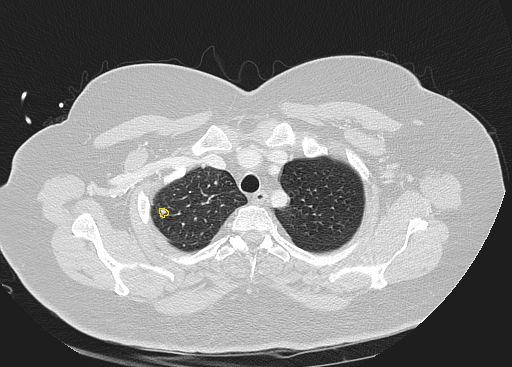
CT of the chest with intravenous contrast, transverse slice, lung window (level -450, width 1500 HU).
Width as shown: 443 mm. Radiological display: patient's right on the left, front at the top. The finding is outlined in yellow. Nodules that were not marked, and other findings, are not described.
A lung nodule is seen in the right upper lobe, close to the pleura; it measures about 0.7 x 0.6 cm on this slice.